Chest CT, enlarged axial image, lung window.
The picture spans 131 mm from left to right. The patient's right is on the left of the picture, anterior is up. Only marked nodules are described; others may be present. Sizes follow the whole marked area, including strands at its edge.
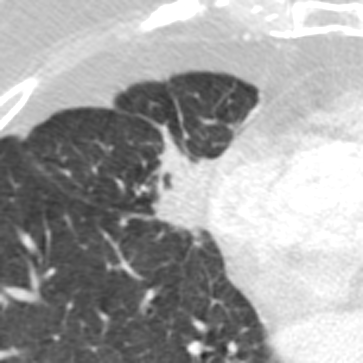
Findings: There is an irregular solid mass in the lung, measuring about 4.2 x 2.8 cm. It is dense throughout, with no ground-glass part.